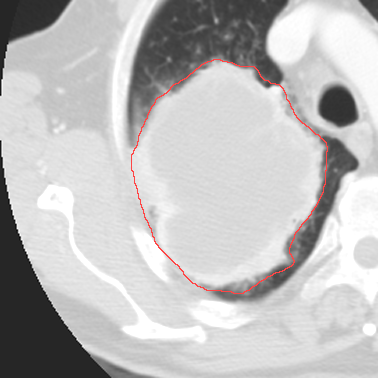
CT of the lungs, enlarged axial image, lung window (level -500, width 1500 HU).
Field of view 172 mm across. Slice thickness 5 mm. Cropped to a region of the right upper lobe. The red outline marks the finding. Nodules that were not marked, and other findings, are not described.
Findings: A solid lung mass is seen in the right upper lobe; it measures about 106 by 88 mm on this slice. It is dense throughout, with no ground-glass part.
Impression: Right upper lobe: solid lung mass, 106 mm. A lung mass over 3 cm is treated as cancer until proven otherwise and usually needs PET/CT and tissue sampling.